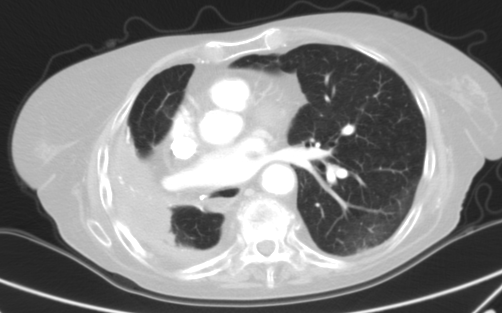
Thoracic CT with intravenous contrast, whole-chest slice followed by magnified views.
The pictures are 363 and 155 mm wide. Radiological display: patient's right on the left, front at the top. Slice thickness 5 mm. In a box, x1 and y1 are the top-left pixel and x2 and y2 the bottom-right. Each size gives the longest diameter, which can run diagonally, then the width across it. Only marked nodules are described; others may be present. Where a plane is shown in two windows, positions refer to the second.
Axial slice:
Solid lesion in the right lung, posteriorly, about 95 by 35 mm. Location on the image: x1=113 y1=125 x2=175 y2=246.
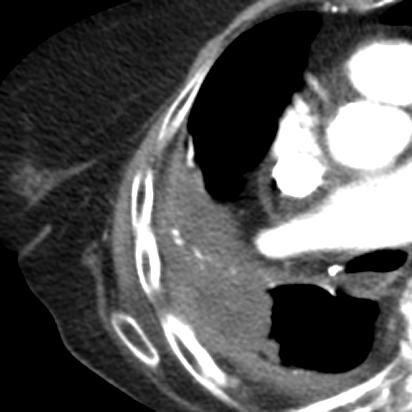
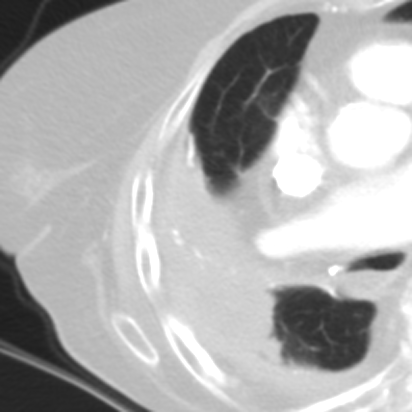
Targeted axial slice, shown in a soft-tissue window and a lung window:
There is a solid lesion in the right lung, measuring about 95 by 35 mm. It is of soft-tissue attenuation, about 20 HU. Location on the image: x1=162 y1=131 x2=282 y2=365.
IMPRESSION: Solid lesion in the right lung, up to 95 mm on these images.